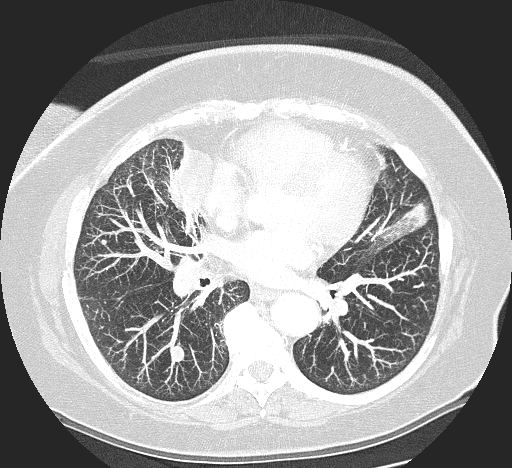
CT of the chest with intravenous contrast, axial maximum intensity projection, 10 mm slab, lung window settings.
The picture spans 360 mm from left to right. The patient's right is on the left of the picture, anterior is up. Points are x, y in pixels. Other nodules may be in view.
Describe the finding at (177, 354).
Round solid nodule in the right lung, posterior, about 12 by 11 mm.
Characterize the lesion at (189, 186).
Solid mass in the right mid zone, anterior, about 48 by 32 mm.